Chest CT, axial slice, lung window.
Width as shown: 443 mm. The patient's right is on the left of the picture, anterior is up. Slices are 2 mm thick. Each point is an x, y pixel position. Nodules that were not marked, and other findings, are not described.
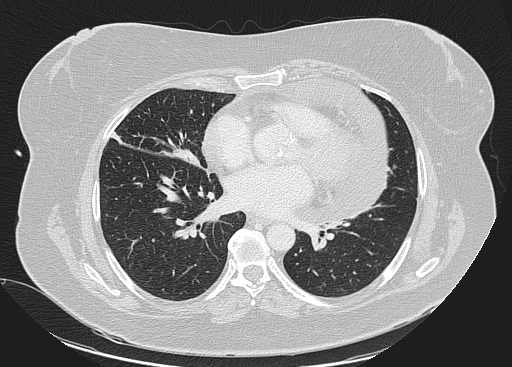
A nodule is seen in the right lower zone, away from the chest wall; it measures about 5 mm on this slice. Position: (154, 240).